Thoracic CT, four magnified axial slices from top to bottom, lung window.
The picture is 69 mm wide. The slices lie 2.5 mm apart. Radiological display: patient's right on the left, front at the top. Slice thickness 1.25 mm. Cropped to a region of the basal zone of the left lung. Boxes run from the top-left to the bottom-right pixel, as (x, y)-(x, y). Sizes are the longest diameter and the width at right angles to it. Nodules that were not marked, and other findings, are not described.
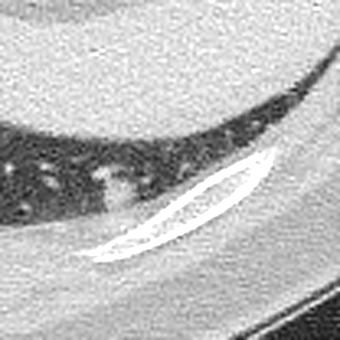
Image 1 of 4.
Solid nodule in the left basal zone, about 8 mm. Position: (105, 180)-(140, 208).
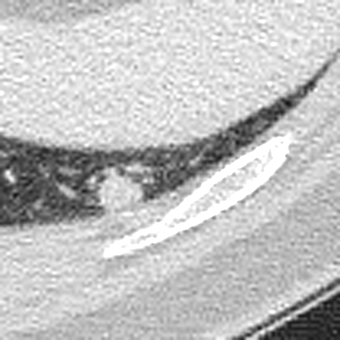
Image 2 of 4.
There is a solid nodule in the basal zone of the left lung, against the costal pleura, measuring about 9 mm. It is of uniform soft-tissue density and hides the vessels within it. Location on the image: (98, 170)-(143, 211).
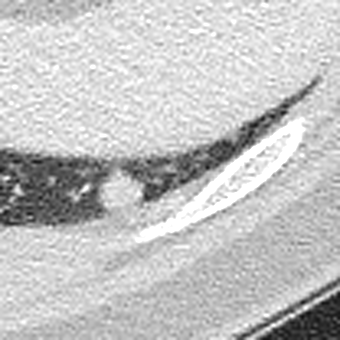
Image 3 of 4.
This slice shows a solid nodule of about 11 by 8 mm in the left basal lung, against the costal pleura. Its bounding box is (98, 173)-(149, 211).
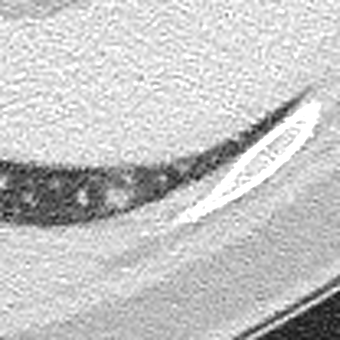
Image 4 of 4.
A solid nodule is seen in the basal zone of the left lung; it measures about 5 mm on this slice. This slice passes near its lower edge. Position: (108, 190)-(133, 211).
Summary: Solid nodule in the left basal zone. It measures 11 by 8 mm on its widest slice and 9 mm from top to bottom, volume about 430 mm³.